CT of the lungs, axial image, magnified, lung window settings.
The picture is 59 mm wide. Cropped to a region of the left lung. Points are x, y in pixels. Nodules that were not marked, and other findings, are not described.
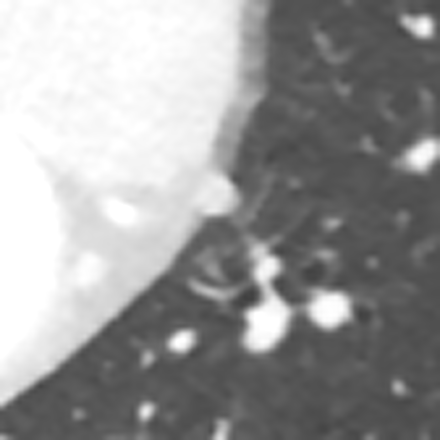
Description: Nodule in the left lung, about 0.6 x 0.5 cm. Position: (231, 205).
Conclusion: Nodule in the left lung, 0.6 cm.